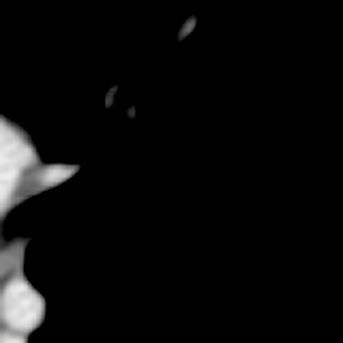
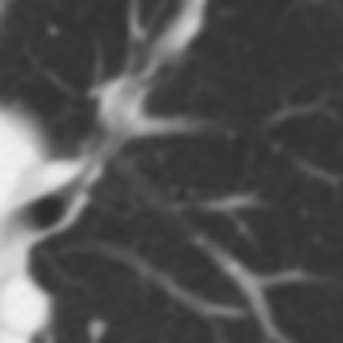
CT of the chest, magnified axial image, shown in a soft-tissue window and a lung window.
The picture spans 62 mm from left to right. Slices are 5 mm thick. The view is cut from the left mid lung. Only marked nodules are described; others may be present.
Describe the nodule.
There is an ovoid solid nodule in the left mid lung, surrounded by aerated lung, measuring about 12 by 8 mm.